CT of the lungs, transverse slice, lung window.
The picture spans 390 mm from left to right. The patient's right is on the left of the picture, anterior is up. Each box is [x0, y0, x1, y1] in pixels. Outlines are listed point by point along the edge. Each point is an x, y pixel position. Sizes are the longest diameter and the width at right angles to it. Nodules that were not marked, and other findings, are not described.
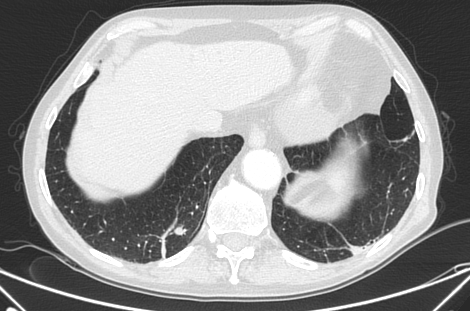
FINDINGS: This slice shows two pulmonary nodules. (1) 10 x 8 mm nodule in the right lower lung, posterior, within [174, 227, 185, 235]. (2) Solid nodule, 14 x 8 mm, in the left lower lobe, posterior, outline 350,251 352,254 355,254 363,250 366,247 352,246 350,247.
Impression: Two pulmonary nodules, one in each lung, the largest 14 mm on this slice.